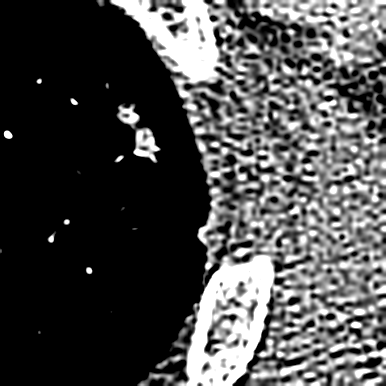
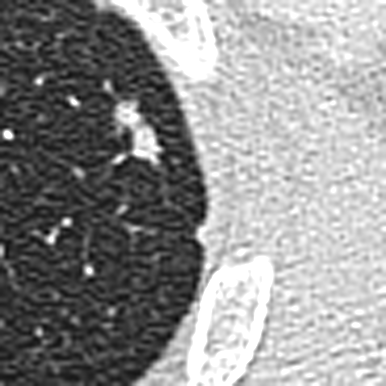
Thoracic CT, targeted transverse slice, shown in a soft-tissue window and a lung window.
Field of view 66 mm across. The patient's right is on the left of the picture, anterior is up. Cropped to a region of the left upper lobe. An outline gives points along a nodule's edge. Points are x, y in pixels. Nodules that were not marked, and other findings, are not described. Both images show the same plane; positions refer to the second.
FINDINGS: Irregular nodule or cluster of touching nodules in the left upper lobe, subpleural, about 11 x 5 mm. It is of uniform soft-tissue density and hides the vessels within it. Its outline runs through 123,101 117,115 137,132 135,153 157,158 162,148 154,128 142,123 137,102.